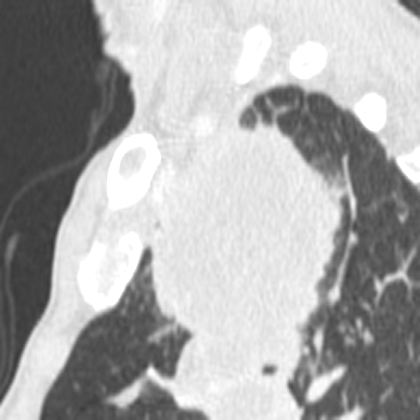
CT of the chest, enlarged sagittal reconstruction, lung window settings.
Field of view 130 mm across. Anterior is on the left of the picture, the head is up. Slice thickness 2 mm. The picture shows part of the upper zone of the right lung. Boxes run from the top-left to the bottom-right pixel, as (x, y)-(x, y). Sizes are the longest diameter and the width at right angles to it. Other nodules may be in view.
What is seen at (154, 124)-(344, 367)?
Solid mass in the right upper zone, about 76 by 62 mm. It is of uniform soft-tissue density and hides the vessels within it.